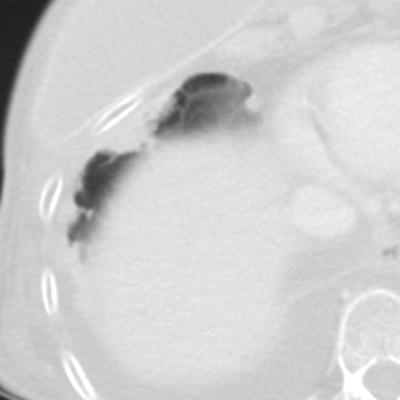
Chest CT, magnified transverse slice, lung window (level -450, width 1500 HU).
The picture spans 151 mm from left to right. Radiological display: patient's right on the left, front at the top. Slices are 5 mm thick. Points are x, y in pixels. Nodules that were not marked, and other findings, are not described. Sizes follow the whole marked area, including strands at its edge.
FINDINGS: This slice shows at least four lesions. (1) Elongated, band-like lesion, 2.2 x 0.7 cm, at (74, 218). (2) 0.7 x 0.5 cm nodule, at (75, 252). (3) Solid lesion, 4.0 x 1.4 cm, at (142, 132). (4) 0.8 x 0.6 cm nodule, at (253, 105).
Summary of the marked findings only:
Multiple pulmonary lesions, up to 4.0 cm here.